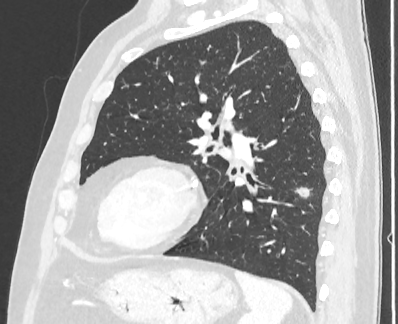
CT of the chest with intravenous contrast, sagittal reformatted image, lung window.
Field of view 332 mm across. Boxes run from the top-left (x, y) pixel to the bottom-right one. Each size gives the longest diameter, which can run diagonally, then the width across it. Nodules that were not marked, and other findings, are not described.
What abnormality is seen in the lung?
This plane shows a solid nodule of about 14 by 10 mm in the lung, posterior.
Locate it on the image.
Position: (294, 186) to (310, 197).